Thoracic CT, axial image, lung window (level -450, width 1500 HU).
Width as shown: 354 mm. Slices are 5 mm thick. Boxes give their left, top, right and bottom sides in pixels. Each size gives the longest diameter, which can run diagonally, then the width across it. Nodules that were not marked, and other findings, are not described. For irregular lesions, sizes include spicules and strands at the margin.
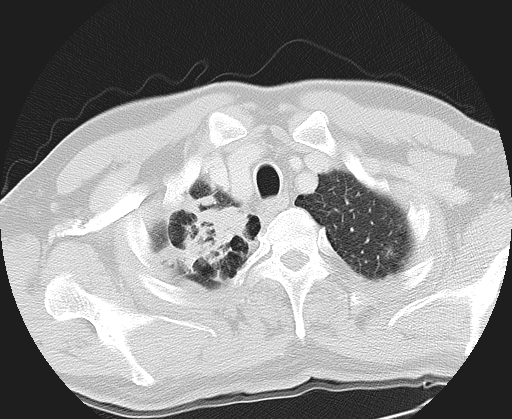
- Findings: Solid mass in the right upper lobe, about 6.2 x 5.5 cm.
- Position: left=173, top=194, right=257, bottom=271.